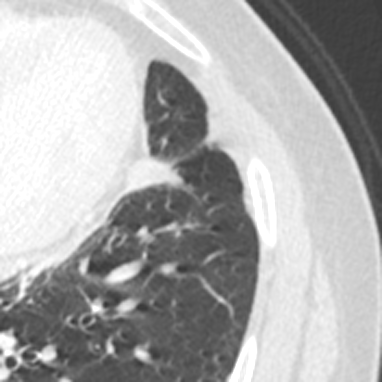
CT of the chest, axial slice, magnified, lung window settings.
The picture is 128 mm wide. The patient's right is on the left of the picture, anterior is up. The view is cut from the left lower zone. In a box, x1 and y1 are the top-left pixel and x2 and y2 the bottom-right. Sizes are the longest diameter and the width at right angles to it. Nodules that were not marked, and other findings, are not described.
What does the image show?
A solid lesion is seen in the lower zone of the left lung; it measures about 1.8 x 1.1 cm on this slice. It is larger on the slices above.
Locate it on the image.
Its bounding box is x1=126 y1=156 x2=178 y2=190.